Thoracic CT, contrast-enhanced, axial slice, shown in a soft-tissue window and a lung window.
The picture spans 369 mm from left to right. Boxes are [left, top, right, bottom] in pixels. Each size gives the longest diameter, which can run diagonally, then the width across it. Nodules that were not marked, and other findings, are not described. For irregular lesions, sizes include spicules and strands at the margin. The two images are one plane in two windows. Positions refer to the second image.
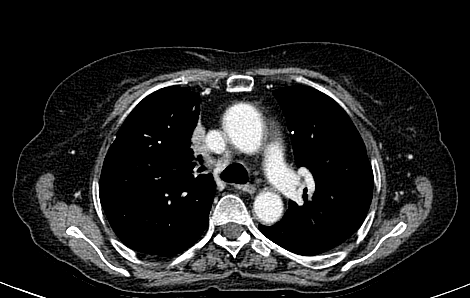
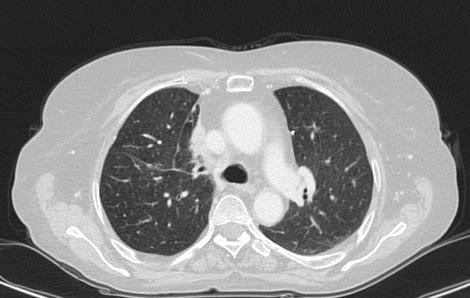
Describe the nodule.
This slice shows a lobulated or irregular solid mass of about 45 by 18 mm in the right lung.
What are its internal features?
It is of uniform soft-tissue density and hides the vessels within it. On the soft-tissue window it remains visible, about 110 HU.
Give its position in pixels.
It lies within [192, 117, 216, 173].